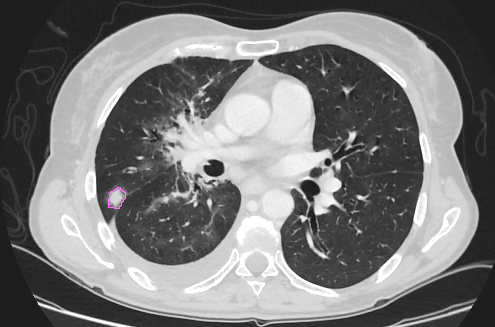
Chest CT, axial image at the level of the middle lung zones, lung window settings.
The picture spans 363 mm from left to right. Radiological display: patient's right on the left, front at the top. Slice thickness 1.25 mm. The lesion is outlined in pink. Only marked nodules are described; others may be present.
Description: A part-solid nodule is seen in the mid zone of the right lung; it measures about 15 x 10 mm on this slice.